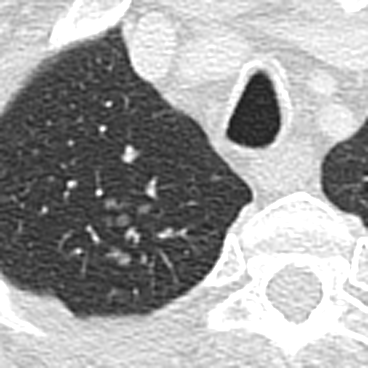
Chest CT, series of six magnified axial images, cranial to caudal, lung window (level -500, width 1500 HU).
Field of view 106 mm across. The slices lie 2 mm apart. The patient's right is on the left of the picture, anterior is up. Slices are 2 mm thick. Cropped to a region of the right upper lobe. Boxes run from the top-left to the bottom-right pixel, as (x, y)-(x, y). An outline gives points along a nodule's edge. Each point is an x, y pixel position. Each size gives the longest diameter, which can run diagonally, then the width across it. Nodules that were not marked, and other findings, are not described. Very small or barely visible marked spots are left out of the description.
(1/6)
Three nodules are seen on this slice. (1) Pulmonary nodule, 0.8 x 0.5 cm, in the right lung, peripheral, outline (113, 248) (108, 257) (121, 268) (129, 268) (132, 265) (130, 254) (121, 248). (2) 0.5 x 0.4 cm subsolid lesion in the right upper lobe, outline (115, 219) (118, 228) (132, 225) (132, 220) (126, 216). (3) Subsolid lesion, 0.5 x 0.3 cm, in the right upper lobe, within (136, 208)-(151, 215).
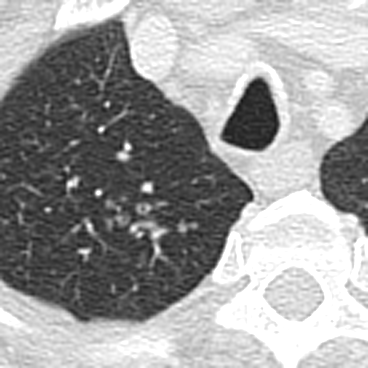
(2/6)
This slice shows three pulmonary nodules. (1) 0.5 x 0.4 cm subsolid lesion in the right upper lobe, within (117, 216)-(132, 228). (2) 0.4 x 0.4 cm subsolid lesion in the right upper lobe, within (139, 203)-(151, 215). (3) 0.6 x 0.3 cm subsolid lesion in the right upper lobe, within (140, 220)-(158, 231).
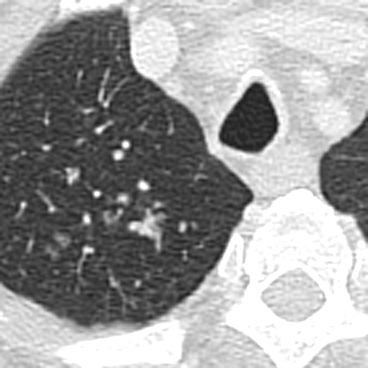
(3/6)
This slice shows four pulmonary nodules. (1) Pulmonary nodule, 0.5 x 0.3 cm, in the right lung, surrounded by aerated lung, within (56, 235)-(73, 246). (2) Pulmonary nodule, 0.5 x 0.4 cm, in the right lung, away from the chest wall, outline (71, 168) (67, 182) (75, 183) (82, 173) (78, 168). (3) 0.6 x 0.5 cm subsolid lesion in the right upper lobe, outline (104, 212) (104, 222) (109, 226) (116, 225) (122, 218) (120, 213). (4) Subsolid lesion, 1.0 x 0.7 cm, in the right upper lobe, outline (166, 216) (159, 213) (133, 226) (143, 234) (158, 239).
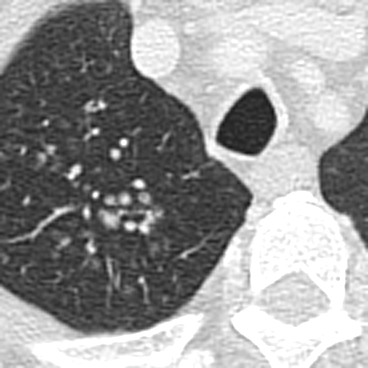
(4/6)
At least four nodules are seen on this slice. (1) 0.6 x 0.4 cm subsolid lesion in the right upper lobe, away from the chest wall, within (102, 214)-(119, 228). (2) 0.8 x 0.5 cm subsolid lesion in the right upper lobe, surrounded by aerated lung, within (107, 195)-(132, 207). (3) 0.5 x 0.4 cm subsolid lesion in the right upper lobe, surrounded by aerated lung, within (139, 192)-(151, 207). (4) 0.6 x 0.6 cm irregular nodule or cluster of touching nodules in the right upper lobe, away from the chest wall, outline (150, 211) (145, 221) (135, 222) (142, 231) (150, 231) (156, 225).
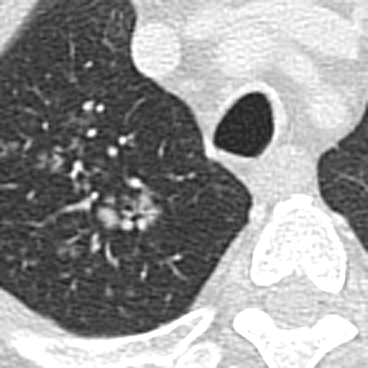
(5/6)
Two nodules are seen on this slice. (1) Subsolid lesion, 0.9 x 0.6 cm, in the right upper lobe, surrounded by aerated lung, outline (97, 208) (96, 214) (108, 231) (118, 231) (122, 224) (119, 212). (2) 1.0 x 0.6 cm subsolid lesion in the right upper lobe, away from the chest wall, outline (143, 192) (139, 198) (139, 211) (150, 223) (155, 223) (162, 213) (154, 206) (151, 195).
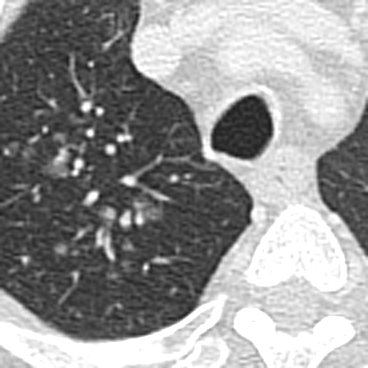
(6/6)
This slice shows at least two nodules. (1) Subsolid lesion, 0.6 x 0.5 cm, in the right upper lobe, within (101, 208)-(119, 223). (2) Subsolid lesion, 0.8 x 0.4 cm, in the right upper lobe, outline (134, 206) (153, 220) (159, 217) (159, 209) (150, 203).
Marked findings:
Multiple pulmonary nodules in the right lung.